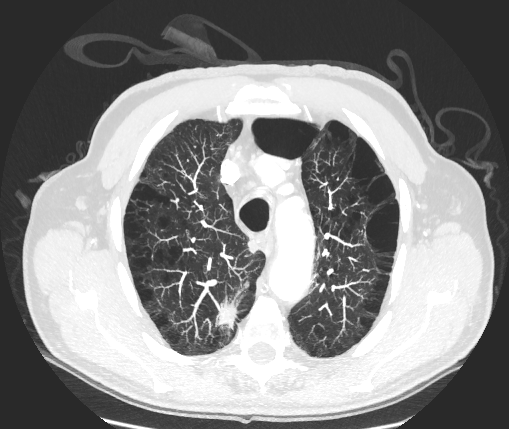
CT of the chest with intravenous contrast, 9 mm axial MIP, lung window (level -550, width 1400 HU).
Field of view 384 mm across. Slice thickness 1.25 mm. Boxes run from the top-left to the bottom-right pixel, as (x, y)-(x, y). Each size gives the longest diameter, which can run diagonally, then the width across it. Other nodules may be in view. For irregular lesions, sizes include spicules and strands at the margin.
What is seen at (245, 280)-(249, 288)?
Nodule, about 6 by 4 mm.
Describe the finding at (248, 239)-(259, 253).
Solid nodule, about 11 by 9 mm.
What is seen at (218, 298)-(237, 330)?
Irregular nodule or cluster of touching nodules in the right upper zone, posteriorly, about 25 by 16 mm.